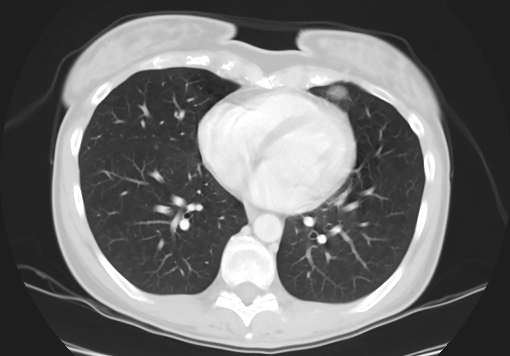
Chest CT with intravenous contrast, series of seven axial images, cranial to caudal, lung window settings.
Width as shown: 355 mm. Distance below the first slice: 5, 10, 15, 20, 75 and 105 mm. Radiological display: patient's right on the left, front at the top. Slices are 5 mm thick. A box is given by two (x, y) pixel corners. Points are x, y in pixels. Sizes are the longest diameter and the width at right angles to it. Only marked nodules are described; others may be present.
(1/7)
An ovoid solid nodule is seen in the left lung, anteriorly; it measures about 15 by 10 mm on this slice. It lies within (327, 86)-(348, 99).
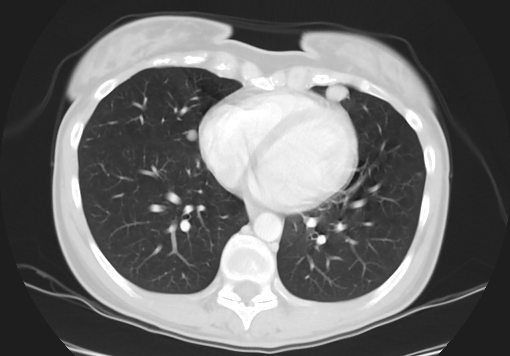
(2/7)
There are two pulmonary nodules on this slice. (1) Nodule, 9 mm, in the right lower lung, within (187, 130)-(197, 141). (2) Solid nodule, 17 by 12 mm, in the left lung, anteriorly, within (325, 86)-(348, 102).
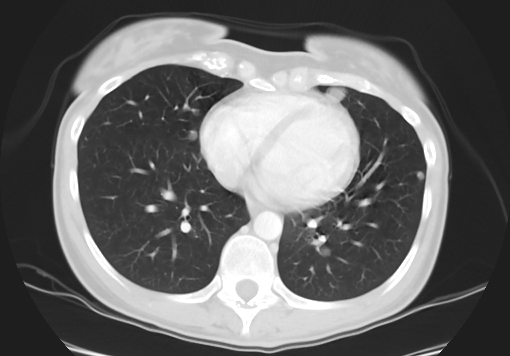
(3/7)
This slice shows four pulmonary nodules. (1) Nodule, 7 mm, in the right lower zone, within (189, 131)-(197, 140). (2) 7 mm nodule in the left lower lung, posteriorly, within (321, 248)-(330, 256). (3) 13 by 8 mm solid nodule in the left lung, anteriorly, within (328, 89)-(346, 99). (4) 7 by 5 mm nodule in the lower zone of the left lung, against the costal pleura, within (417, 172)-(424, 180).
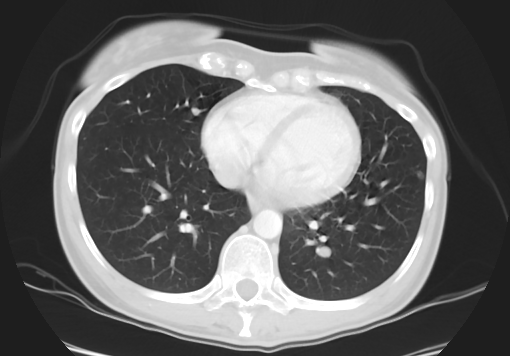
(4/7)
Two nodules are seen on this slice. (1) Nodule, 10 by 9 mm, in the lower zone of the left lung, posterior, away from the chest wall, within (317, 246)-(331, 257). (2) Nodule, 7 by 5 mm, in the left lower lung, abutting the pleura, within (417, 171)-(425, 178).
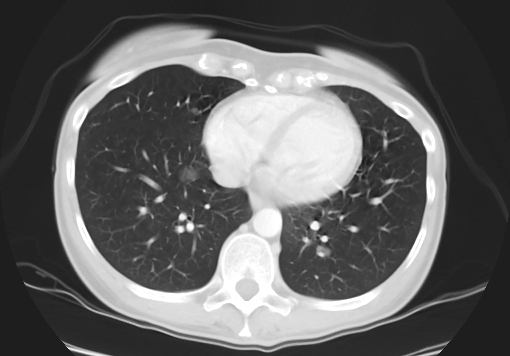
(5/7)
This slice shows three pulmonary nodules. (1) Solid nodule, 13 by 11 mm, in the right lower zone, within (180, 166)-(198, 181). (2) 5 mm nodule in the right lower zone, anteriorly, at (194, 109). (3) 12 by 6 mm nodule in the lower zone of the left lung, posteriorly, within (317, 247)-(332, 256).
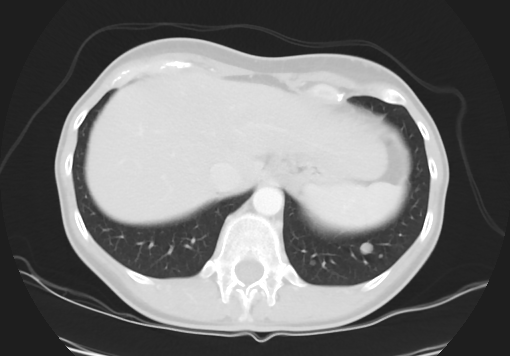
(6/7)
Two nodules are seen on this slice. (1) 4 mm nodule in the lower zone of the left lung, posterior, within (310, 261)-(316, 265). (2) Nodule, 10 by 8 mm, in the left lower zone, posterior, within (360, 243)-(373, 255).
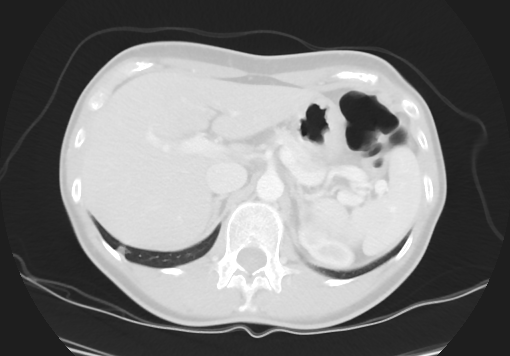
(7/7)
There is an ovoid nodule in the right lower lung, measuring about 8 by 6 mm. Location on the image: (116, 246)-(126, 255).
Impression: These slices show multiple nodules in both lungs.